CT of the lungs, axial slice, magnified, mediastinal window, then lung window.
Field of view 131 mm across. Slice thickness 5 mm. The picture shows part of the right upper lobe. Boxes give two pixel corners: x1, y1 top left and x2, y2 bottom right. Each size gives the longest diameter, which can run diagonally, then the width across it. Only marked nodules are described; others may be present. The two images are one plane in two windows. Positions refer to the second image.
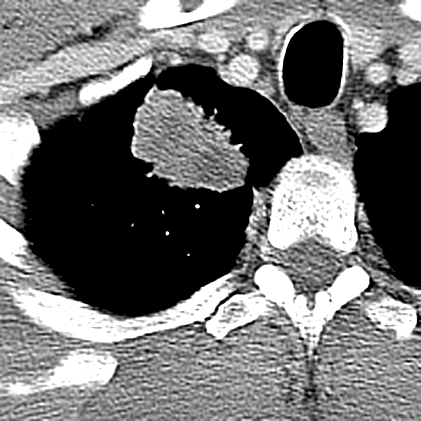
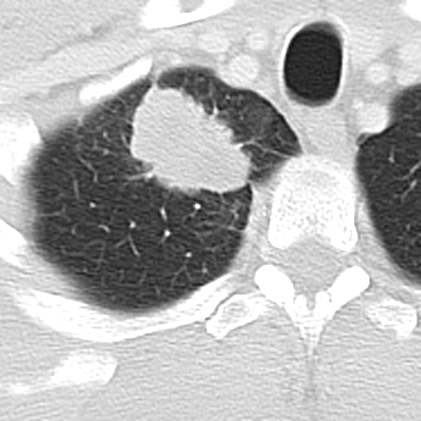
{"findings": "Solid mass in the right upper lobe, about 44 x 30 mm.", "appearance": "On the soft-tissue window it remains visible, about 50 HU.", "position": "x1=131 y1=86 x2=256 y2=195.", "impression": "Right upper lobe: solid mass, 44 mm."}